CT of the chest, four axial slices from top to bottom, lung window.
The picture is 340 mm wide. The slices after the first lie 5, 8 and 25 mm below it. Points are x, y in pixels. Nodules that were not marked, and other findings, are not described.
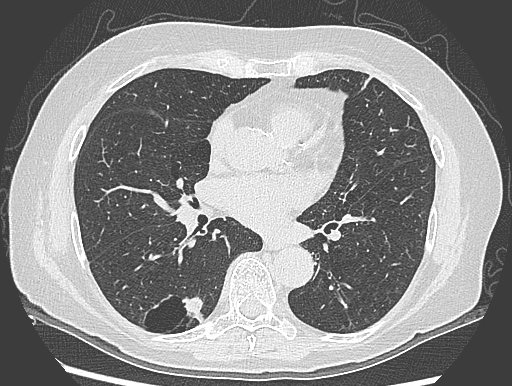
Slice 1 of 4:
Solid lung nodule in the right lung, posterior, about 1.5 x 1.3 cm. It is of uniform soft-tissue density and hides the vessels within it. It lies at (193, 306).
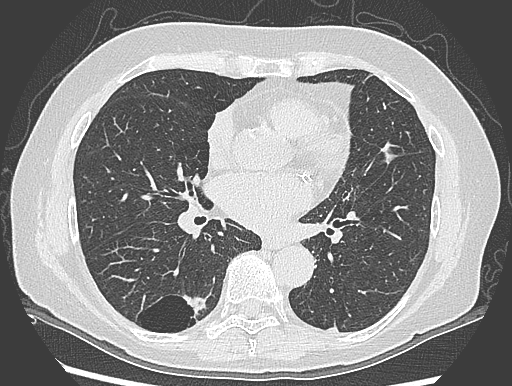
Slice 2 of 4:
A solid lung nodule is seen in the right lung, posterior; it measures about 1.7 x 1.1 cm on this slice. Location on the image: (195, 302).
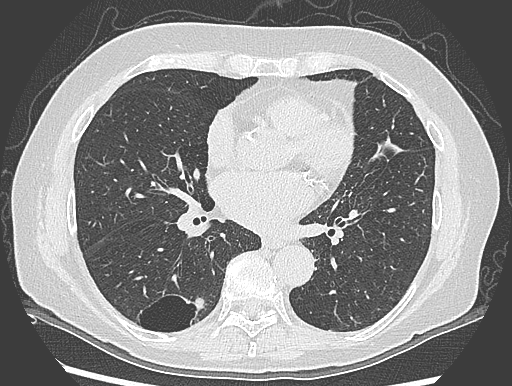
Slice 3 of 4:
A solid lung nodule is seen in the right lung, posteriorly; it measures about 0.6 x 0.5 cm on this slice. This slice passes near its lower edge. Location on the image: (199, 303).
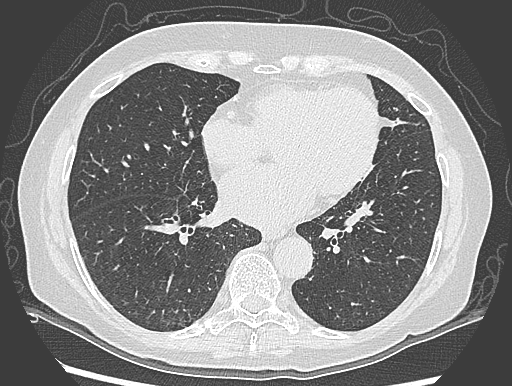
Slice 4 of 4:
No nodule is marked on this slice.
Conclusion: Solid lung nodule in the right lung, up to 1.7 cm on these images.